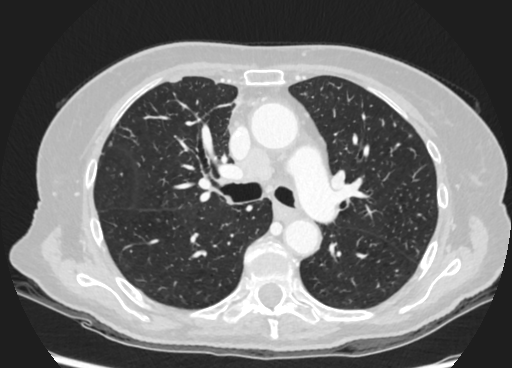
Chest CT, contrast-enhanced, axial slice through the mid lungs, lung window.
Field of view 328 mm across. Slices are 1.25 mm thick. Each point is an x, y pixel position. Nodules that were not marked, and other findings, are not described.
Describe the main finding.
Lung nodule in the right mid lung, surrounded by aerated lung, about 2 mm.
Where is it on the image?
Location on the image: (122, 174).